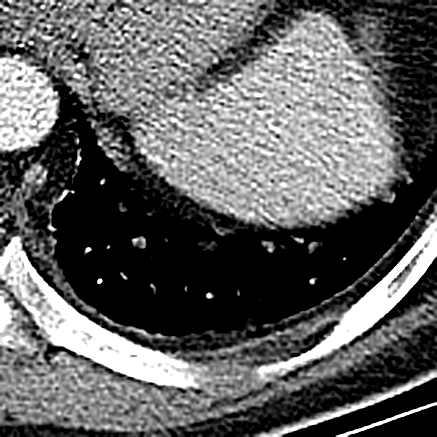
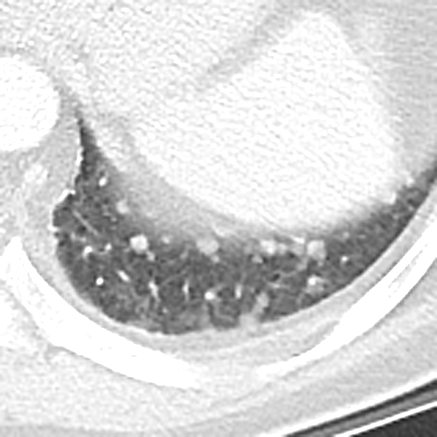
Thoracic CT, targeted transverse slice, mediastinal window, then lung window.
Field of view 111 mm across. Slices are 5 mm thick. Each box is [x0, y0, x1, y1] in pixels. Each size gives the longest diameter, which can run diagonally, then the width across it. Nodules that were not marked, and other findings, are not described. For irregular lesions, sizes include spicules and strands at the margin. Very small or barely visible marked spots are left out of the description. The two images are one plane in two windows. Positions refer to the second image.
{"findings": "This slice shows at least eight nodules. (1) 5 x 3 mm nodule, within [116, 200, 129, 217]. (2) 8 x 5 mm nodule, within [133, 233, 154, 262]. (3) 7 x 5 mm nodule, within [197, 238, 220, 262]. (4) Cluster of touching nodules or irregular nodule, 11 x 6 mm, against the costal pleura, within [235, 291, 270, 325]. (5) 21 x 9 mm cluster of touching nodules or irregular nodule, within [243, 238, 325, 272]. (6) Nodule, 6 mm, within [304, 274, 323, 298]. (7) 4 mm nodule, within [387, 189, 397, 204]. (8) Nodule, 3 mm, within [404, 175, 414, 187]."}